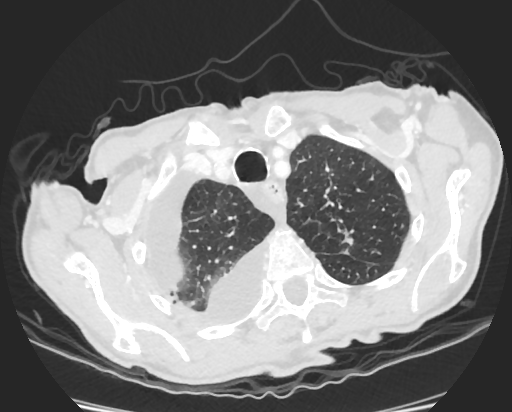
Chest CT, contrast-enhanced, an overview slice, then enlarged views.
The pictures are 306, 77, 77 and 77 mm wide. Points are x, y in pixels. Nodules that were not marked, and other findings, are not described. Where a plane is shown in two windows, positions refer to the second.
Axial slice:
This slice shows at least two nodules. (1) 4 mm solid nodule in the left upper lobe, posterior, surrounded by aerated lung, at (346, 251). (2) 10 x 9 mm irregular nodule or cluster of touching nodules in the left upper lobe, posteriorly, surrounded by aerated lung, at (350, 241).
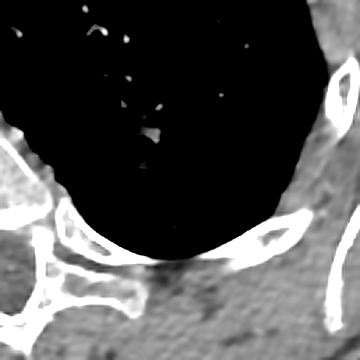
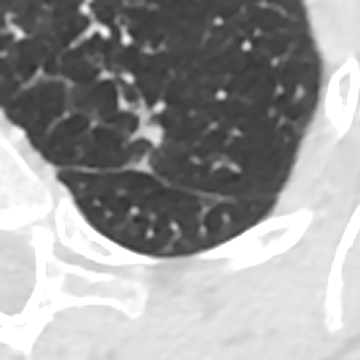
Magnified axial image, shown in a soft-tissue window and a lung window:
At least two nodules are seen on this slice. (1) Solid nodule, 4 mm, away from the chest wall, at (144, 164). (2) Irregular nodule or cluster of touching nodules, 10 x 9 mm, away from the chest wall, at (153, 133).
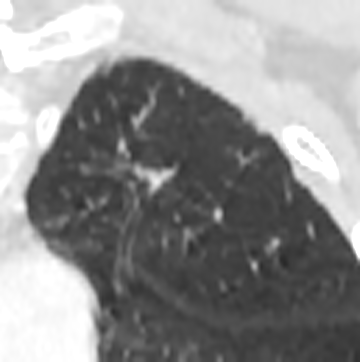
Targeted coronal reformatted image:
There is a solid nodule in the lung, measuring about 6 mm. Location on the image: (153, 179).
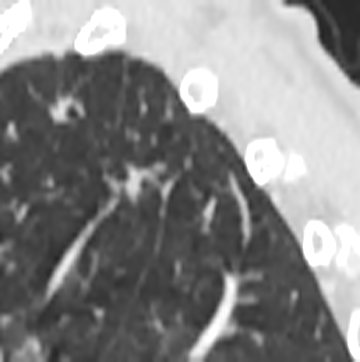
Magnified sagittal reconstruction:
There are three pulmonary nodules on this plane. (1) 7 x 4 mm nodule, at (60, 115). (2) Solid nodule, 8 x 5 mm, at (133, 186). (3) 4 mm solid nodule, at (159, 186).
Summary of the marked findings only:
Multiple pulmonary nodules in the left lung.